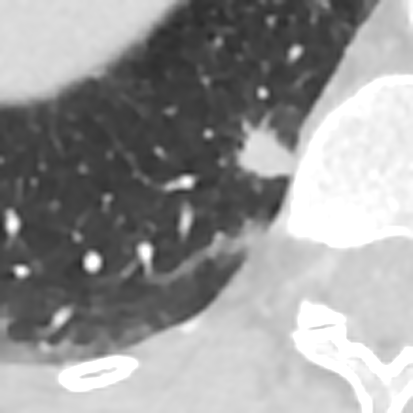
Chest CT, enlarged axial image, lung window (level -450, width 1500 HU).
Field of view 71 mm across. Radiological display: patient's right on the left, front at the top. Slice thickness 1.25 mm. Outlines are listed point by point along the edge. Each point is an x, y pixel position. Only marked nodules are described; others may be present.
{"findings": "Solid nodule in the lung, about 10 x 10 mm.", "position": "Its outline runs through 258,126 239,153 240,166 260,181 289,177 298,157 284,146 275,126."}